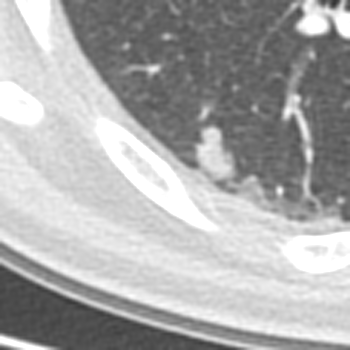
Thoracic CT, six magnified axial slices from top to bottom, lung window (level -600, width 1600 HU).
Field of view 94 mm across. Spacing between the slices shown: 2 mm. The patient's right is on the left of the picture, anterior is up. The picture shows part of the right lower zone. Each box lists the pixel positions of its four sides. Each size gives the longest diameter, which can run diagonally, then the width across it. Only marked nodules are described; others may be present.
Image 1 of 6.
There is a solid nodule in the right lower zone, measuring about 1.5 x 1.0 cm. Position: left=196, top=129, right=235, bottom=183.
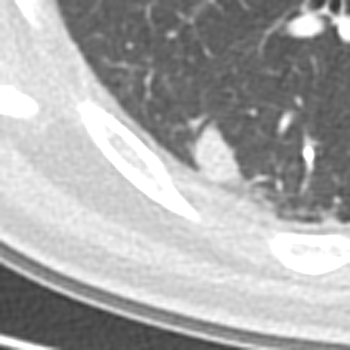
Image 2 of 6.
There is a solid nodule in the lower zone of the right lung, abutting the pleura, measuring about 1.9 x 1.2 cm. It is dense throughout, with no ground-glass part. Its bounding box is left=193, top=124, right=245, bottom=189.
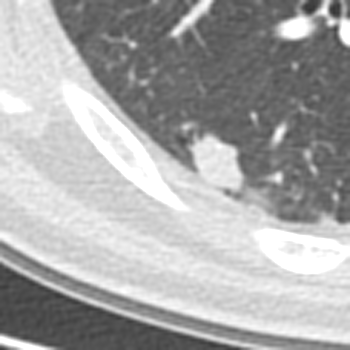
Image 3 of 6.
There is a solid nodule in the right lower zone, against the costal pleura, measuring about 1.9 x 1.3 cm. Position: left=188, top=135, right=248, bottom=195.
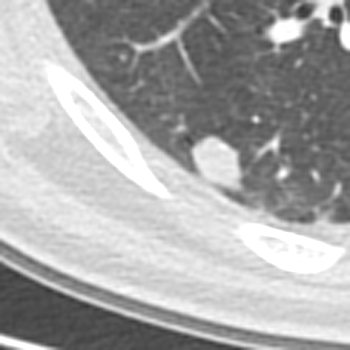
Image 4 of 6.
Solid nodule in the lower zone of the right lung, in contact with the chest wall pleura, about 1.7 x 1.1 cm. Location on the image: left=194, top=138, right=245, bottom=189.
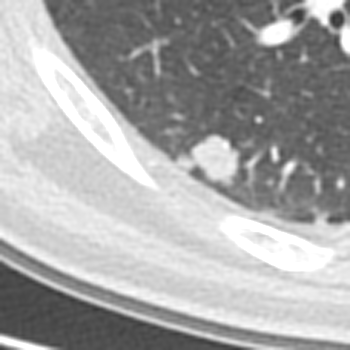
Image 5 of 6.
This slice shows a solid nodule of about 1.7 x 1.4 cm in the lower zone of the right lung, in contact with the chest wall pleura. Position: left=178, top=135, right=238, bottom=189.
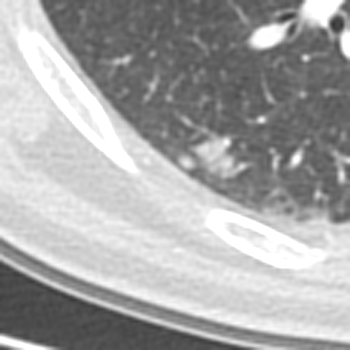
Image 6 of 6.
There are two pulmonary nodules on this slice. (1) 0.5 x 0.5 cm solid nodule in the right lower lung, within left=181, top=154, right=198, bottom=171. (2) Solid nodule, 1.4 x 1.0 cm, in the lower zone of the right lung, within left=195, top=139, right=238, bottom=180.
Impression: Solid nodule in the right lower lung. It is 1.9 x 1.3 cm at its widest and spans 11 mm craniocaudally.